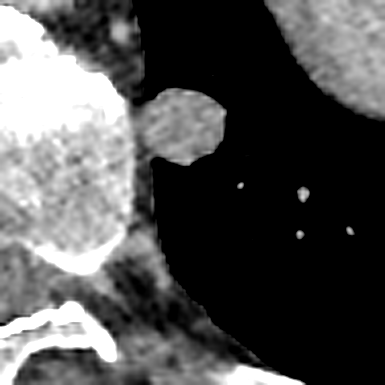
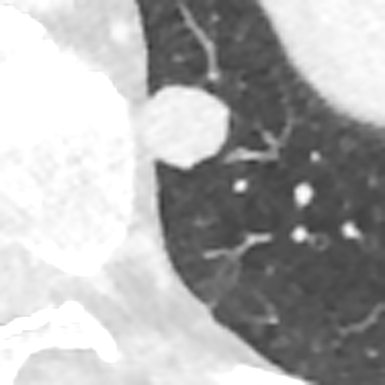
CT of the chest, targeted axial image, shown in a soft-tissue window and a lung window.
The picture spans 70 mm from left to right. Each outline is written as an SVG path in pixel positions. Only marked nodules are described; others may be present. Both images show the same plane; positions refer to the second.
- Findings: There is a solid nodule in the lung, measuring about 1.6 x 1.6 cm.
- Appearance: It is dense throughout, with no ground-glass part. On the soft-tissue window it remains visible, about 50 HU.
- Position: M159 92L147 107L148 149L161 162L183 171L211 162L228 145V108L220 96L197 90Z.
- Impression: Solid nodule in the lung, 1.6 cm.